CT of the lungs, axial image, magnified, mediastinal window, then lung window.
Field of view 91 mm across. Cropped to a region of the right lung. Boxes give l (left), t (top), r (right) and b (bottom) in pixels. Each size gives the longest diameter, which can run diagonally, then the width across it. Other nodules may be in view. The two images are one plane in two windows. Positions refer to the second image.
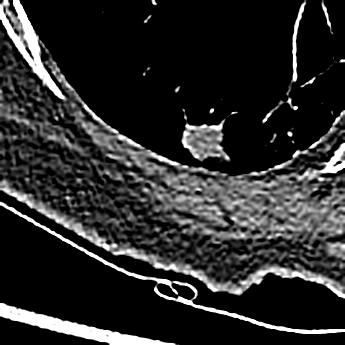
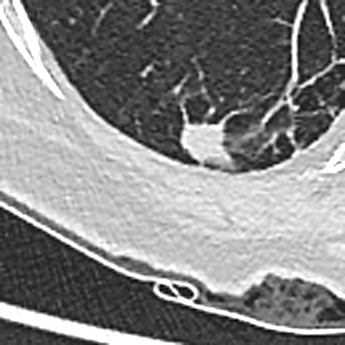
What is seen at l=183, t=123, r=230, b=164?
Solid lung nodule in the right lung, about 15 by 13 mm. It is dense throughout, with no ground-glass part. It is of soft-tissue attenuation, about 50 HU.